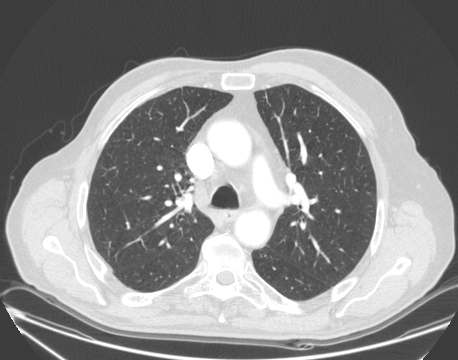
CT of the chest, contrast-enhanced, series of six axial images, cranial to caudal, lung window.
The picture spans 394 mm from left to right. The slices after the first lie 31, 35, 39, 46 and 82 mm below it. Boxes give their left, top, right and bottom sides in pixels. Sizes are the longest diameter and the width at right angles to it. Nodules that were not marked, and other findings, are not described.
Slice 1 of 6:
No nodule is marked on this slice.
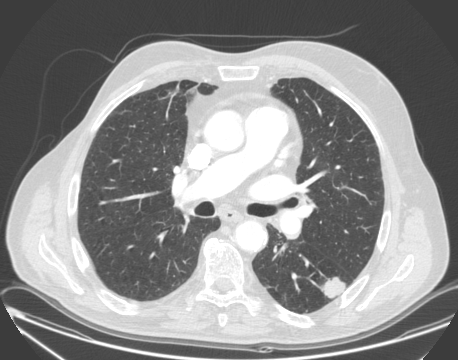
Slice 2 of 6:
There is a solid lung mass in the left lung, posterior, measuring about 20 x 17 mm. It is larger on the slices below. Location on the image: left=323, top=278, right=345, bottom=298.
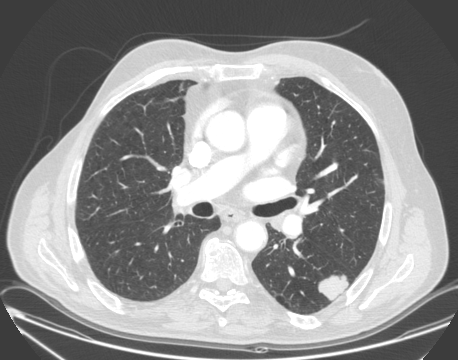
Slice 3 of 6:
It measures about 27 x 21 mm on this slice. Location on the image: left=319, top=276, right=348, bottom=301.
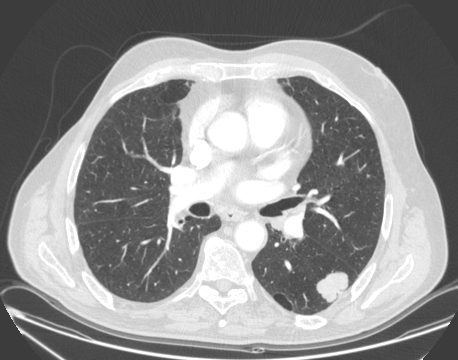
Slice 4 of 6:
The lung mass measures about 29 x 24 mm here. It is dense throughout, with no ground-glass part. Location on the image: left=317, top=273, right=348, bottom=302.
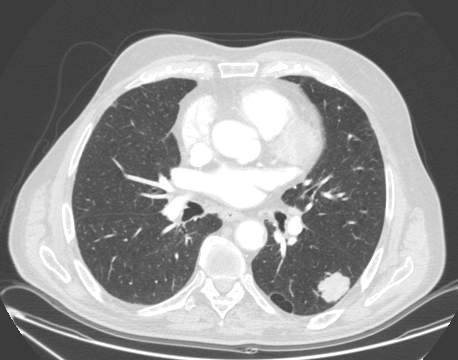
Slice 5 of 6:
At this level it is about 28 x 22 mm. Position: left=319, top=273, right=349, bottom=302.
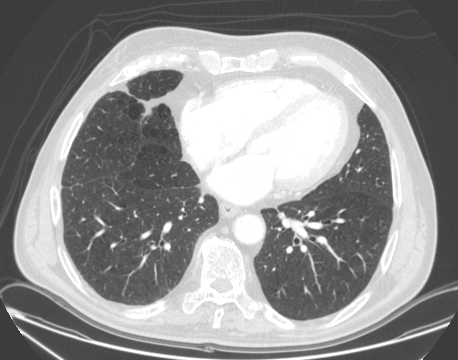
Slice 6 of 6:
No marked nodule on this slice.
IMPRESSION: Solid lung mass in the left lung. It has a volume of about 9.2 mL and a craniocaudal extent of 28 mm.